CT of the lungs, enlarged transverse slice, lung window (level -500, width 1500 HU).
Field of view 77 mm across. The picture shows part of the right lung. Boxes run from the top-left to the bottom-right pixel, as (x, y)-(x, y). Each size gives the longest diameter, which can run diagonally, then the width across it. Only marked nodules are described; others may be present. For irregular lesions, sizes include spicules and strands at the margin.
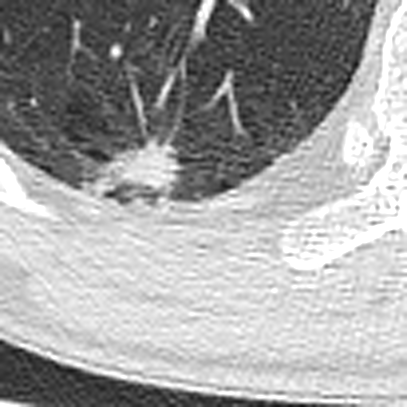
There is a lobulated or irregular solid pulmonary nodule in the right lung, abutting the pleura, measuring about 18 by 9 mm. It is of uniform soft-tissue density and hides the vessels within it. Position: (87, 144)-(179, 200).